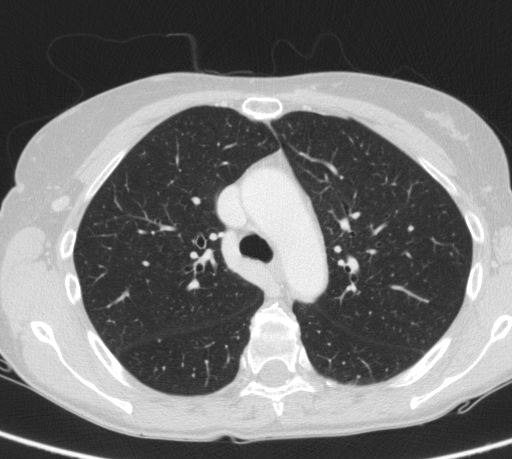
Thoracic CT with intravenous contrast, five axial slices from top to bottom, lung window.
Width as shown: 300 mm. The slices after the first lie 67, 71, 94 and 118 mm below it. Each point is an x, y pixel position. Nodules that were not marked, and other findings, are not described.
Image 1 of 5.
Nodule in the right upper lung, posteriorly, surrounded by aerated lung, about 3 mm. It lies at (159, 340).
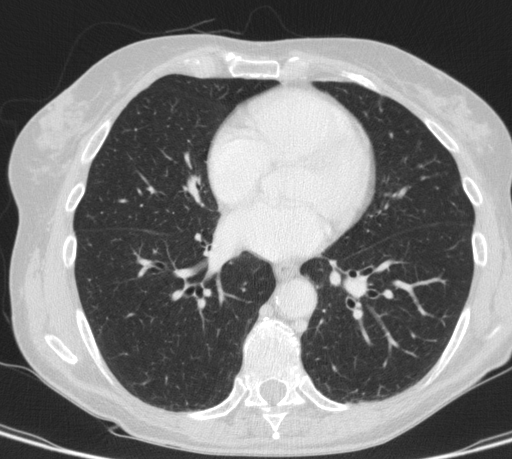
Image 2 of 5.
No nodule is recorded at this level.
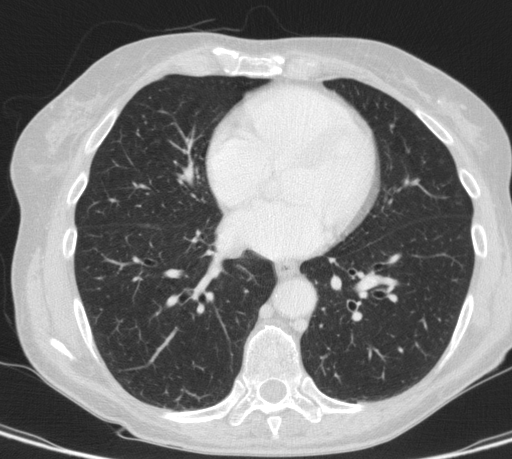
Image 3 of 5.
No nodule is marked on this slice.
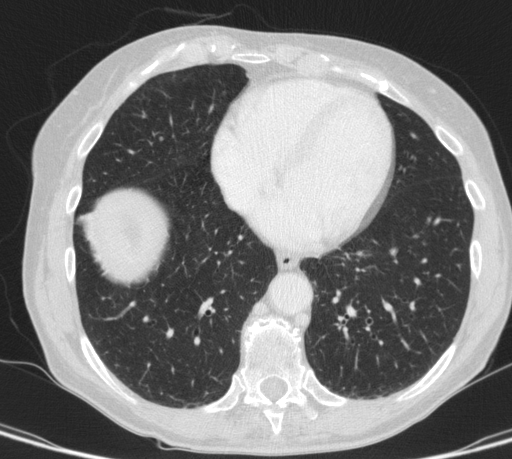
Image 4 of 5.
A nodule is seen in the basal zone of the right lung, anteriorly, surrounded by aerated lung; it measures about 3 mm on this slice. Location on the image: (161, 138).
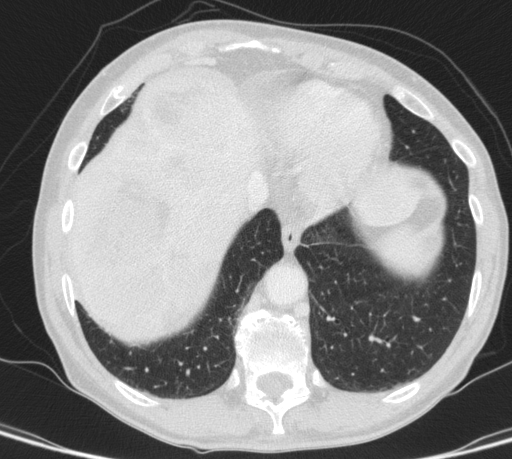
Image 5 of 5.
No marked nodule on this slice.
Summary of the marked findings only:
These slices show two nodules in the right lung.